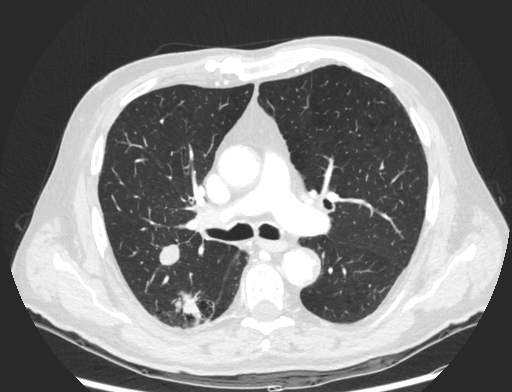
CT of the chest with intravenous contrast, series of six axial images, cranial to caudal, lung window (level -550, width 1400 HU).
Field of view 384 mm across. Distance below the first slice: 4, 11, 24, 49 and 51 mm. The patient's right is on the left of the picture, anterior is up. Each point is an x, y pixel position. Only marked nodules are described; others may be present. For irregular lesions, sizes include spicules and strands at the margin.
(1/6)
This slice shows at least two nodules. (1) 19 x 16 mm solid nodule in the right lung, surrounded by aerated lung, at (170, 255). (2) 29 x 19 mm cluster of touching nodules or irregular nodule in the right mid zone, posteriorly, at (186, 303).
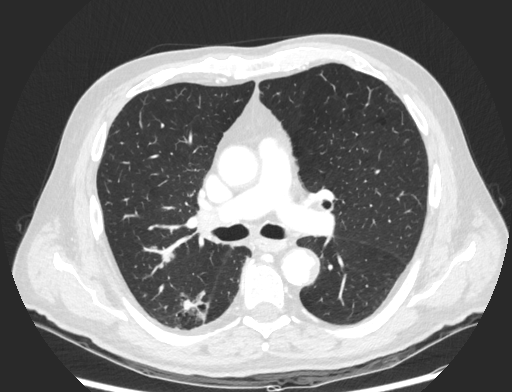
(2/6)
This slice shows at least two nodules. (1) 16 x 8 mm solid nodule in the right lung, at (167, 257). (2) Cluster of touching nodules or irregular nodule, 24 x 20 mm, in the mid zone of the right lung, posteriorly, at (201, 308).
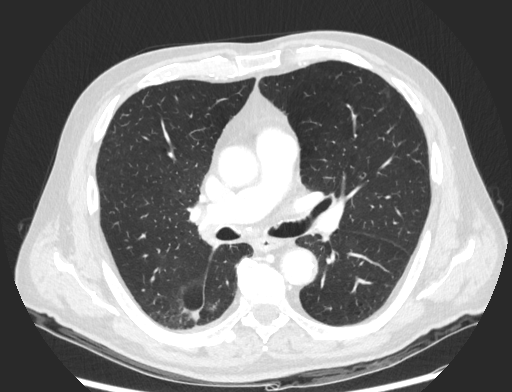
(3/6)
At least two nodules are seen on this slice. (1) 15 x 13 mm irregular nodule or cluster of touching nodules in the right mid lung, posterior, at (194, 315). (2) 6 mm nodule in the mid zone of the right lung, posterior, peripheral, at (213, 307).
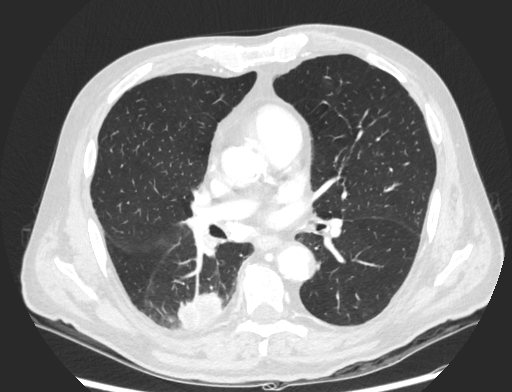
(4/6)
This slice shows two pulmonary lesions. (1) Nodule, 5 mm, in the right mid lung, posterior, abutting the pleura, at (171, 321). (2) Solid mass, 40 x 24 mm, in the mid zone of the right lung, posteriorly, at (203, 309).
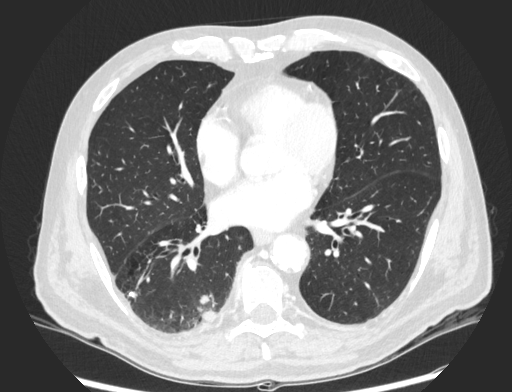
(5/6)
At least two nodules are seen on this slice. (1) Nodule, 8 x 6 mm, in the right lower zone, posterior, at (133, 295). (2) 23 x 17 mm irregular nodule or cluster of touching nodules in the mid zone of the right lung, posterior, at (209, 316).
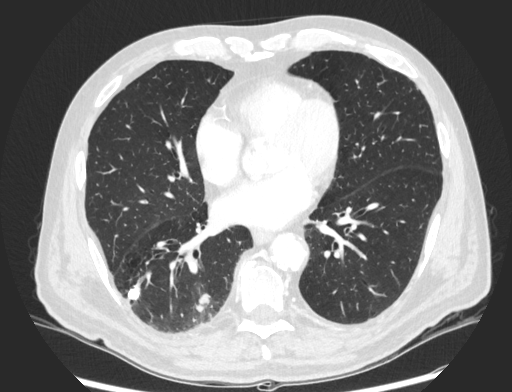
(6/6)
This slice shows at least two nodules. (1) 13 x 10 mm nodule in the right lower zone, posteriorly, subpleural, at (135, 292). (2) 15 x 12 mm irregular nodule or cluster of touching nodules in the right mid lung, posteriorly, at (204, 301).
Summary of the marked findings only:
Multiple pulmonary lesions in the right lung.